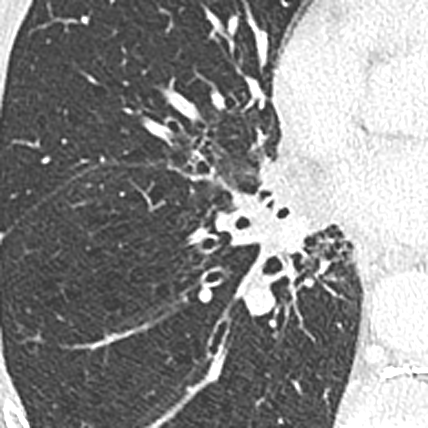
Chest CT, series of eight enlarged axial images, cranial to caudal, lung window settings.
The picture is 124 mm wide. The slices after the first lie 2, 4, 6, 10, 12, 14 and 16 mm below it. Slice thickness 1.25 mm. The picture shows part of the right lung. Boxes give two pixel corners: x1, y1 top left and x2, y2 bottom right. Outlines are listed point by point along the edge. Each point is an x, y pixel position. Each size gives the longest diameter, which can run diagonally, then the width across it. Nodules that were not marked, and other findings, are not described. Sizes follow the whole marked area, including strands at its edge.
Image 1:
A solid mass is seen in the right lung; it measures about 28 x 25 mm on this slice. It is of uniform soft-tissue density and hides the vessels within it. Its bounding box is x1=243 y1=157 x2=332 y2=248.
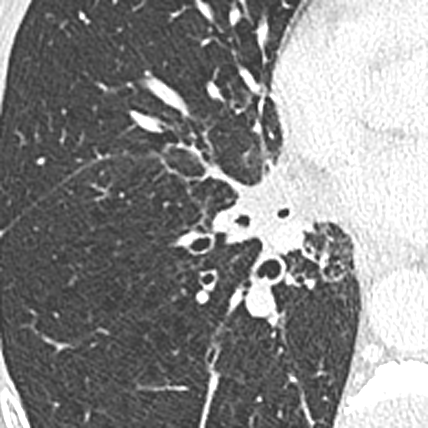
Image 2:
The mass measures about 30 x 27 mm here. Position: x1=238 y1=157 x2=339 y2=250.
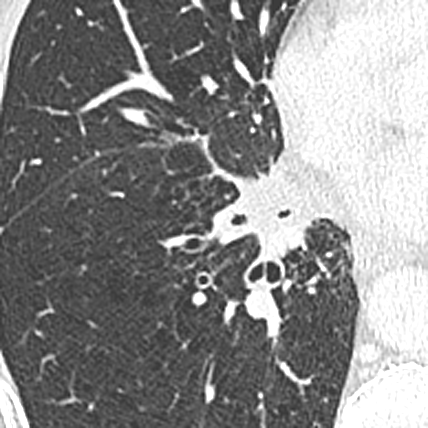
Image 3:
At this level it is about 34 x 31 mm. Location on the image: x1=236 y1=152 x2=345 y2=262.
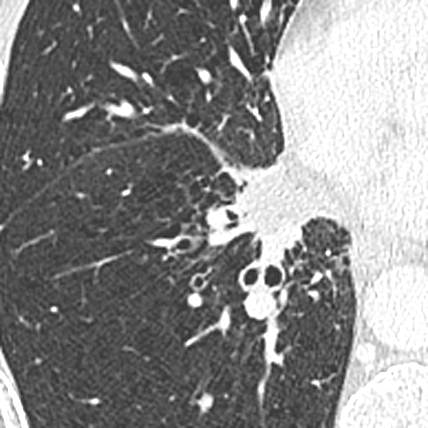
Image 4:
It measures about 29 x 28 mm on this slice. It lies within x1=234 y1=163 x2=334 y2=259.
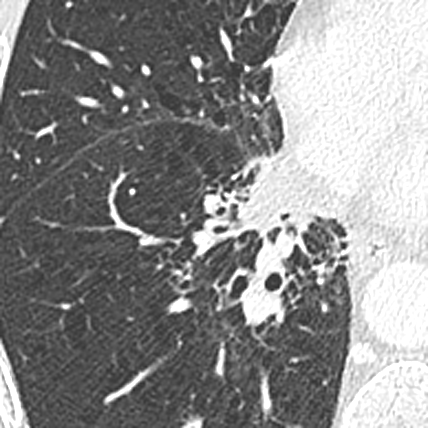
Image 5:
It measures about 30 x 23 mm on this slice. Its bounding box is x1=238 y1=152 x2=337 y2=235.
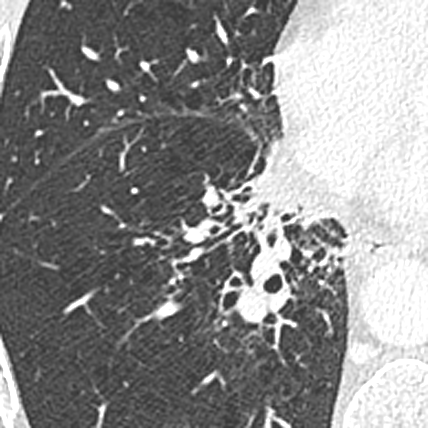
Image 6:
The mass measures about 28 x 17 mm here. Its bounding box is x1=254 y1=146 x2=343 y2=223.
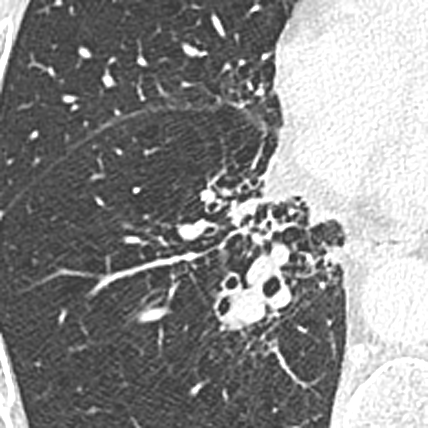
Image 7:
At this level it is about 30 x 18 mm. Its outline runs through 283,130 267,168 267,201 270,204 285,204 301,198 309,211 311,225 339,217 339,202 299,166 290,148 288,135.
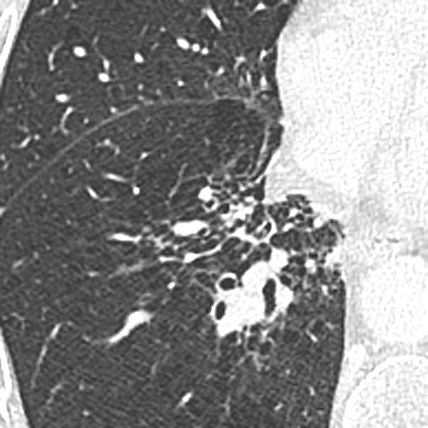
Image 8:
At this level it is about 27 x 17 mm. Its edge follows 285,136 269,175 267,201 283,202 297,195 321,213 334,213 336,199 308,182 297,171.
Impression: Solid mass in the right lung, up to 34 mm on these images. A lung mass over 3 cm is treated as cancer until proven otherwise and usually needs PET/CT and tissue sampling.